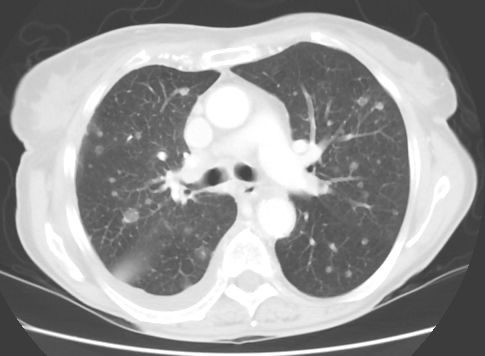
CT of the lungs, six axial slices from top to bottom, lung window settings.
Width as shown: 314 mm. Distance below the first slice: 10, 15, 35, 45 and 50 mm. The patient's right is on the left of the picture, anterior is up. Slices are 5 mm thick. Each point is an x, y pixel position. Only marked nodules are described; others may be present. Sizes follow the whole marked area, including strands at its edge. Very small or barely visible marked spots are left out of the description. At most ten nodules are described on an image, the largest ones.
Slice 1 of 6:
This slice shows many nodules. (1) Nodule, 5 mm, in the right lung, subpleural, at (101, 133). (2) Nodule, 6 mm, in the mid zone of the right lung, at (100, 150). (3) 6 by 4 mm nodule in the right lung, away from the chest wall, at (111, 179). (4) 12 by 10 mm nodule in the right mid zone, surrounded by aerated lung, at (131, 215). (5) Nodule, 6 mm, in the right lung, anterior, at (185, 91). (6) 5 mm nodule in the left lung, posteriorly, surrounded by aerated lung, at (328, 269). (7) Nodule, 6 by 4 mm, in the mid zone of the left lung, posteriorly, at (349, 274). (8) 8 by 6 mm nodule in the mid zone of the left lung, surrounded by aerated lung, at (354, 166). (9) 9 by 6 mm nodule in the left lung, anteriorly, at (361, 102). (10) Nodule, 8 by 6 mm, in the mid zone of the left lung, anteriorly, at (380, 106).
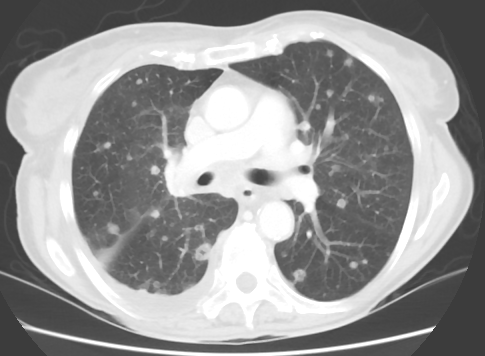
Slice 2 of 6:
This slice shows many nodules. (1) 9 by 6 mm nodule in the right mid zone, posteriorly, at (113, 228). (2) 6 mm nodule in the right mid lung, at (155, 170). (3) Nodule, 6 mm, in the right mid zone, away from the chest wall, at (155, 214). (4) Nodule, 8 by 5 mm, in the mid zone of the right lung, posterior, at (156, 284). (5) 14 by 10 mm nodule in the mid zone of the right lung, posteriorly, abutting the mediastinal or hilar structures, at (204, 250). (6) Nodule, 9 mm, in the left mid zone, posteriorly, abutting the mediastinal or hilar structures, at (300, 276). (7) Cluster of touching nodules or irregular nodule, 10 by 6 mm, in the left mid lung, surrounded by aerated lung, at (334, 168). (8) 6 mm nodule in the mid zone of the left lung, surrounded by aerated lung, at (342, 203). (9) 6 mm nodule in the left mid lung, anterior, subpleural, at (348, 61). (10) Nodule, 6 mm, in the left mid zone, posteriorly, at (353, 265).
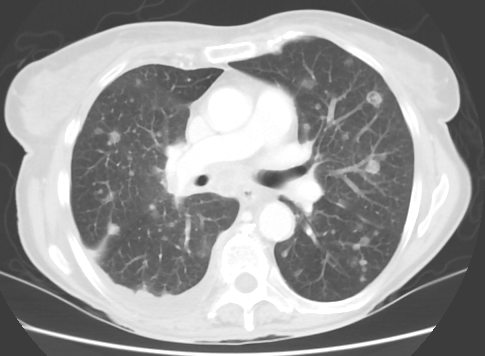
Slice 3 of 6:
Numerous pulmonary nodules are seen on this slice. (1) 6 mm nodule in the right mid zone, peripheral, at (98, 132). (2) 12 by 9 mm nodule in the right mid zone, away from the chest wall, at (115, 137). (3) 10 by 8 mm nodule in the mid zone of the right lung, posteriorly, at (114, 230). (4) Nodule, 9 by 6 mm, in the left mid zone, anteriorly, at (306, 85). (5) 5 mm nodule in the mid zone of the left lung, at (308, 127). (6) 6 mm nodule in the left mid zone, anterior, close to the pleura, at (349, 62). (7) 13 by 7 mm irregular nodule or cluster of touching nodules in the left mid zone, posterior, surrounded by aerated lung, at (364, 242). (8) Nodule, 9 by 6 mm, in the left mid lung, posteriorly, close to the pleura, at (363, 262). (9) Nodule, 10 by 9 mm, in the left mid zone, away from the chest wall, at (374, 166). (10) 13 by 10 mm nodule in the left mid zone, anterior, peripheral, at (374, 97).
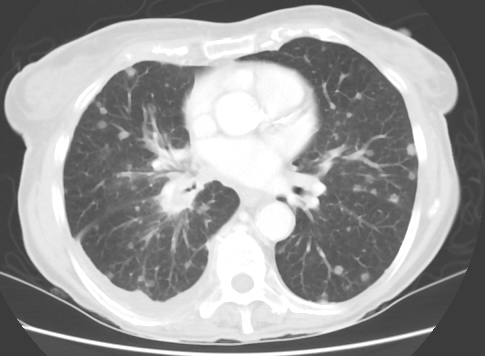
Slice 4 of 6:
This slice shows many nodules. (1) 10 by 5 mm nodule in the right lung, anteriorly, subpleural, at (102, 109). (2) Nodule, 7 mm, in the right lung, anteriorly, at (102, 125). (3) 9 by 5 mm nodule in the right lung, surrounded by aerated lung, at (124, 135). (4) Nodule, 6 mm, in the right lung, anteriorly, abutting the pleura, at (131, 72). (5) 8 by 5 mm nodule in the right lung, posteriorly, subpleural, at (150, 284). (6) Nodule, 9 by 6 mm, in the right lung, at (203, 208). (7) Cluster of touching nodules or irregular nodule, 6 by 3 mm, in the left mid lung, posterior, against the costal pleura, at (324, 293). (8) Nodule, 8 mm, in the mid zone of the left lung, posteriorly, surrounded by aerated lung, at (338, 270). (9) 7 by 5 mm nodule in the mid zone of the left lung, posteriorly, peripheral, at (366, 277). (10) Nodule, 9 by 6 mm, in the left mid zone, in contact with the chest wall pleura, at (411, 150).
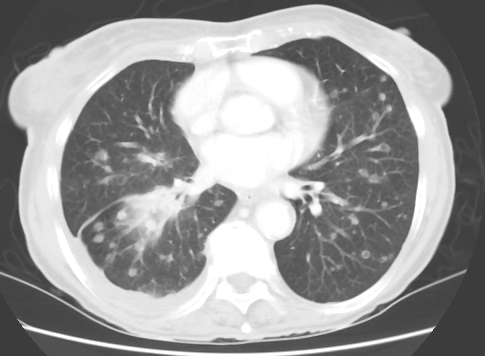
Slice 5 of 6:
Numerous pulmonary lesions are seen on this slice. (1) 10 by 8 mm nodule in the right lung, surrounded by aerated lung, at (101, 155). (2) 9 by 5 mm nodule in the right lower zone, posterior, subpleural, at (110, 256). (3) Nodule, 8 by 6 mm, in the right lung, posteriorly, close to the pleura, at (133, 272). (4) 49 by 36 mm group of merging nodules or irregular mass in the right lower lobe, posterior, at (161, 202). (5) 8 mm nodule in the left mid zone, anterior, at (335, 94). (6) Nodule, 6 mm, in the left lung, posterior, at (366, 255). (7) Nodule, 16 by 8 mm, in the mid zone of the left lung, away from the chest wall, at (375, 178). (8) Nodule, 6 mm, in the left lung, surrounded by aerated lung, at (375, 115). (9) 7 by 5 mm nodule in the left lung, anteriorly, abutting the pleura, at (384, 78). (10) 9 mm nodule in the left mid zone, surrounded by aerated lung, at (384, 147).
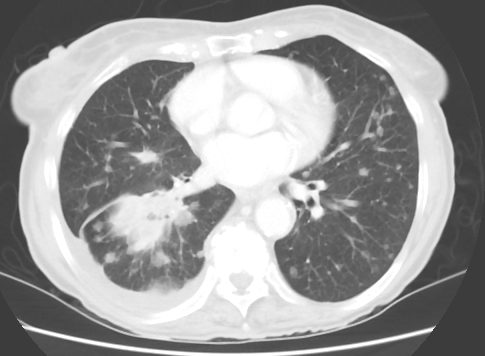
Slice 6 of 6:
Numerous pulmonary lesions are seen on this slice. (1) 10 by 8 mm nodule in the right lower lung, posteriorly, peripheral, at (111, 256). (2) 8 by 5 mm nodule in the right lung, posteriorly, close to the pleura, at (132, 271). (3) Nodule, 16 by 12 mm, in the lower zone of the right lung, surrounded by aerated lung, at (148, 156). (4) Irregular mass or group of merging nodules, 62 by 51 mm, in the right lower lobe, posteriorly, in contact with the chest wall pleura, at (146, 222). (5) 25 by 11 mm nodule in the right lower zone, posterior, at (163, 284). (6) Nodule, 6 mm, in the right lower lung, posteriorly, at (199, 253). (7) 18 by 8 mm cluster of touching nodules or irregular nodule in the left lung, posterior, subpleural, at (293, 271). (8) 7 by 5 mm nodule in the mid zone of the left lung, at (363, 172). (9) Nodule, 7 mm, in the left lung, surrounded by aerated lung, at (380, 131). (10) 6 mm nodule in the left lung, anteriorly, at (391, 89).
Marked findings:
These slices show multiple lesions in both lungs.